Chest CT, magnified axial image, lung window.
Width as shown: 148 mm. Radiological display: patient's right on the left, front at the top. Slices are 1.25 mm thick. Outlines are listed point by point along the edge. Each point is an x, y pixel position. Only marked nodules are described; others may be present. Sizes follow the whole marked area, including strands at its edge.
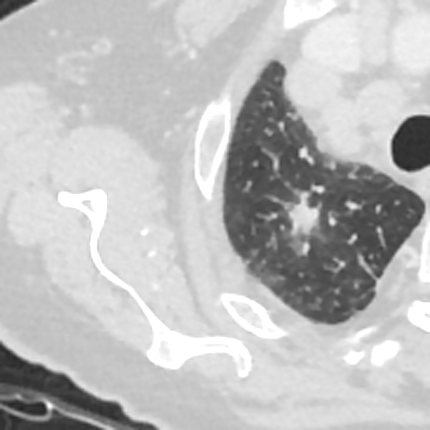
Findings: There is a solid nodule in the lung, measuring about 2.2 x 1.3 cm. It is larger on the slices above. Its edge follows 311,193 299,193 295,204 284,206 291,221 287,245 295,255 301,255 306,251 307,246 300,236 309,235 319,215 309,204.